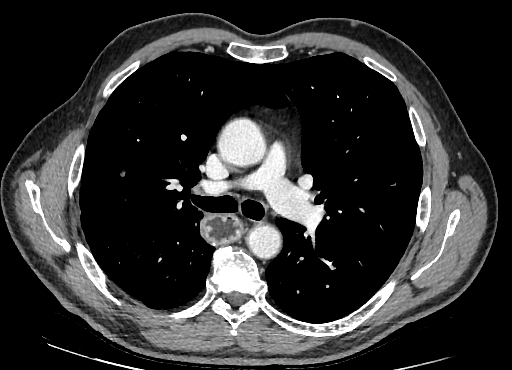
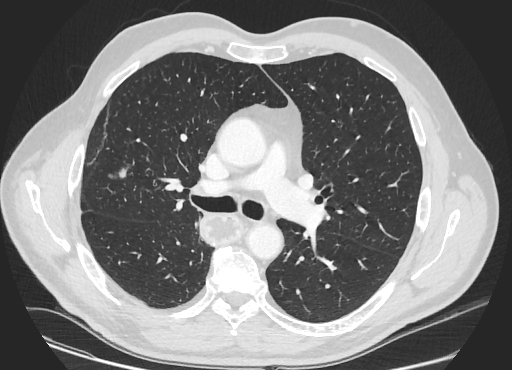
Chest CT, axial image, shown in a soft-tissue window and a lung window.
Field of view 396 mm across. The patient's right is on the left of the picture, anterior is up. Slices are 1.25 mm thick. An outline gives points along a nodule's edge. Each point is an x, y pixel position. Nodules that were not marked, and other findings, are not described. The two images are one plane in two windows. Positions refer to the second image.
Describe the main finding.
A nodule is seen in the right lung, surrounded by aerated lung; it measures about 1.4 x 0.8 cm on this slice.
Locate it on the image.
Its outline runs through 131,165 128,165 125,169 122,168 119,172 116,172 116,173 122,179 126,177 127,169.